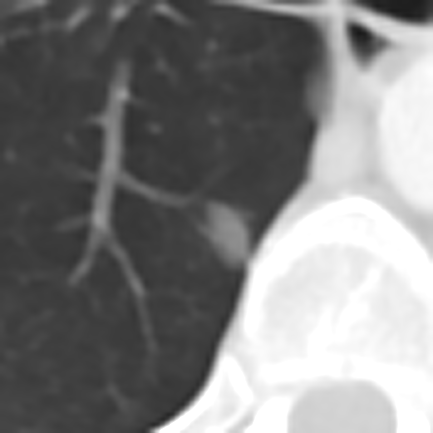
Chest CT, magnified transverse slice, lung window settings.
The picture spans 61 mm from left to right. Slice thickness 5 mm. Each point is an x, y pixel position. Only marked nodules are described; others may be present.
A solid nodule is seen in the lung; it measures about 9 x 6 mm on this slice. It lies at (228, 233).